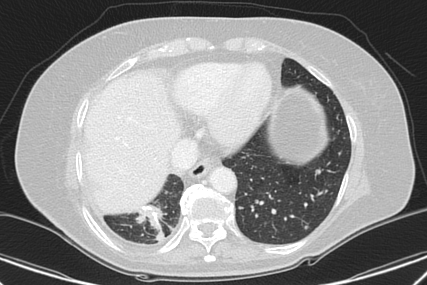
CT of the lungs with intravenous contrast, axial image, lung window (level -450, width 1500 HU).
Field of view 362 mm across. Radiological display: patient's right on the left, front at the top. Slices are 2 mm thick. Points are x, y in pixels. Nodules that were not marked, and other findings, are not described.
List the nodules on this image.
This slice shows two pulmonary nodules. (1) Lung nodule, 0.4 x 0.3 cm, in the left basal zone, posteriorly, close to the pleura, at (306, 227). (2) 0.6 x 0.5 cm lung nodule in the left basal lung, away from the chest wall, at (317, 171).